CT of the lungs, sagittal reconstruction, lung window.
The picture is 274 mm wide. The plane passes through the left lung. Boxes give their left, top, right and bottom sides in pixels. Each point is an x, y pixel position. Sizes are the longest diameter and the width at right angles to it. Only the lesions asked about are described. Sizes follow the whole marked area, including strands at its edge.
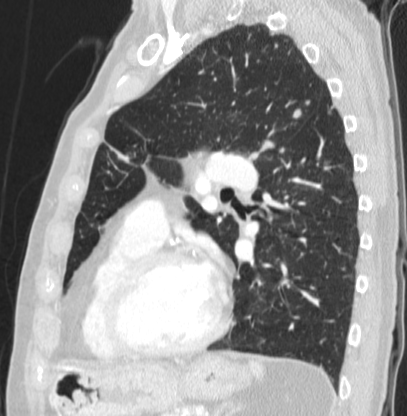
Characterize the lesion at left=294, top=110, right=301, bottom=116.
Nodule in the left upper lung, posteriorly, about 6 mm.
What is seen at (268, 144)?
Irregular nodule or cluster of touching nodules in the left upper lobe, about 18 x 7 mm. It is dense throughout, with no ground-glass part.
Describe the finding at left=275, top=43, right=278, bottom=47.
Nodule in the left upper zone, posteriorly, about 3 mm.